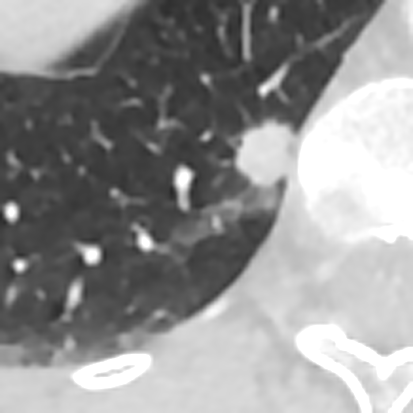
CT of the chest, axial image, magnified, lung window (level -450, width 1500 HU).
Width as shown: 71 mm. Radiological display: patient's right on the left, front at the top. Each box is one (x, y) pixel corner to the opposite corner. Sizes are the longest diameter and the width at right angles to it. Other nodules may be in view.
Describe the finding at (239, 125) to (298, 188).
Solid nodule, about 12 by 11 mm. It is of uniform soft-tissue density and hides the vessels within it.